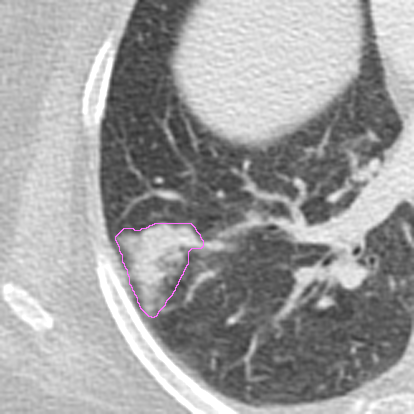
Chest CT, targeted axial slice, lung window.
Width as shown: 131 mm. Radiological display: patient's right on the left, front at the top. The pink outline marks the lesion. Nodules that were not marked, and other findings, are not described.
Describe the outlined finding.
Mass in the lung, about 3.1 x 2.5 cm.